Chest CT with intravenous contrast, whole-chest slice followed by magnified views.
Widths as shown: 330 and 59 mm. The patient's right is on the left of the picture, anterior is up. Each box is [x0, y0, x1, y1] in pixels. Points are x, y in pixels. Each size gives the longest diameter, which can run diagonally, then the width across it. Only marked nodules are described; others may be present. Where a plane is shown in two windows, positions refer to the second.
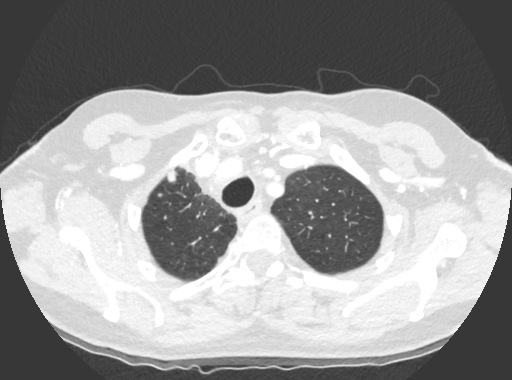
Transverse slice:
Two nodules are seen on this slice. (1) Nodule, 0.3 x 0.2 cm, in the right apical lung, anterior, at (160, 194). (2) 0.9 x 0.7 cm solid nodule in the right apical zone, anterior, abutting the pleura, within [167, 170, 177, 182].
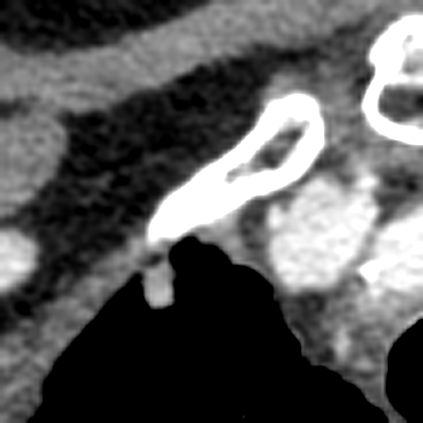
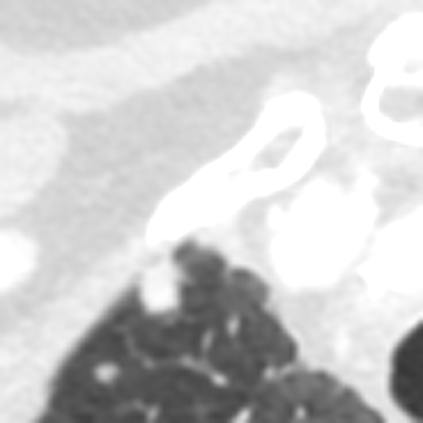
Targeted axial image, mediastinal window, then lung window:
Two nodules are seen on this slice. (1) Nodule, 0.3 x 0.2 cm, within [97, 363, 114, 380]. (2) Solid nodule, 0.9 x 0.7 cm, abutting the pleura, within [138, 257, 188, 316].
IMPRESSION: Multiple pulmonary nodules in the right lung.